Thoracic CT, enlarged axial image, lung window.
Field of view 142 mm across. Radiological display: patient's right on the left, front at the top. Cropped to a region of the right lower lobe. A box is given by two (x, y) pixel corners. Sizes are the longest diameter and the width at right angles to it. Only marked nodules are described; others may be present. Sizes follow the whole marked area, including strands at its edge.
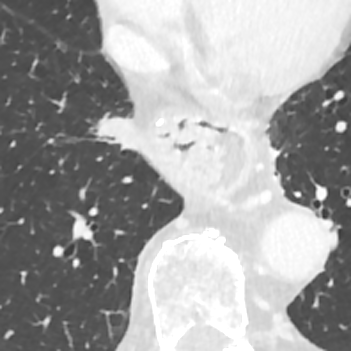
FINDINGS: There is a cluster of touching nodules or irregular nodule in the right lower lobe, measuring about 27 by 14 mm. Location on the image: (96, 114)-(153, 160).